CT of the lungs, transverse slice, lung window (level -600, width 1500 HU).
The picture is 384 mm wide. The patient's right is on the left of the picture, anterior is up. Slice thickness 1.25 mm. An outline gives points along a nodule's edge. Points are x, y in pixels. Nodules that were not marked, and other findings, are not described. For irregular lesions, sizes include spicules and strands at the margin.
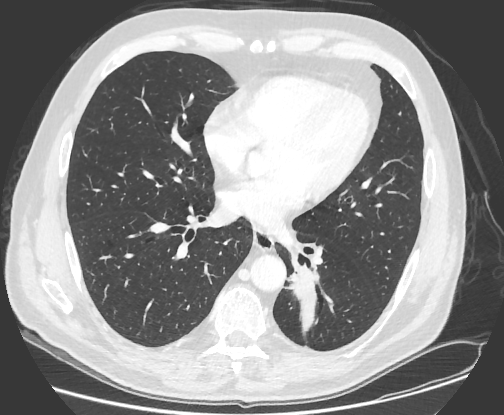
Solid mass in the left lower lung, posterior, about 44 x 17 mm. It is dense throughout, with no ground-glass part. Its edge follows (302, 272) (299, 276) (293, 275) (295, 282) (293, 290) (303, 302) (303, 320) (306, 324) (306, 329) (310, 329) (313, 320) (313, 306) (316, 295) (312, 279).